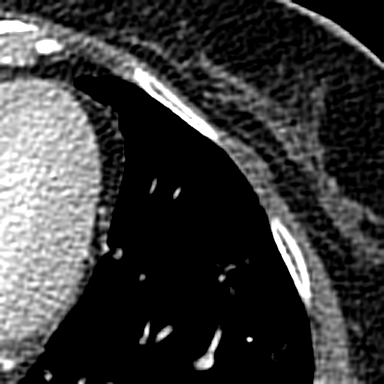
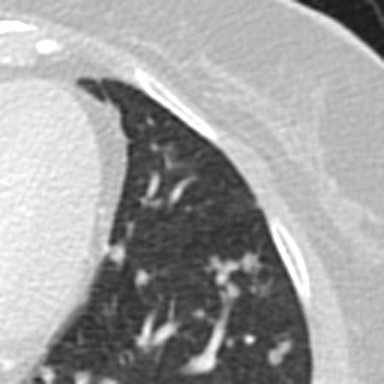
Chest CT, targeted axial image, shown in a soft-tissue window and a lung window.
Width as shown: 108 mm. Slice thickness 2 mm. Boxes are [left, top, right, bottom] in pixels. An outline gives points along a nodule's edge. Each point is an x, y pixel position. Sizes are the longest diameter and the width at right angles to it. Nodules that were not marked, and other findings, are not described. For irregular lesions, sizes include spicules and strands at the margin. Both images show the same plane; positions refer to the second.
Findings: This slice shows at least five nodules. (1) Nodule, 8 by 5 mm, outline 120,241 108,253 111,261 117,263 122,271 128,250. (2) Nodule, 6 mm, away from the chest wall, within [135, 270, 151, 289]. (3) Cluster of touching nodules or irregular nodule, 18 by 13 mm, peripheral, within [205, 253, 265, 299]. (4) Irregular nodule or cluster of touching nodules, 8 by 6 mm, subpleural, within [249, 277, 281, 299]. (5) Nodule, 9 by 5 mm, peripheral, outline 290,343 283,342 271,351 270,364 274,368 283,365 284,358 292,350.
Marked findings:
Multiple pulmonary nodules, up to 18 mm here.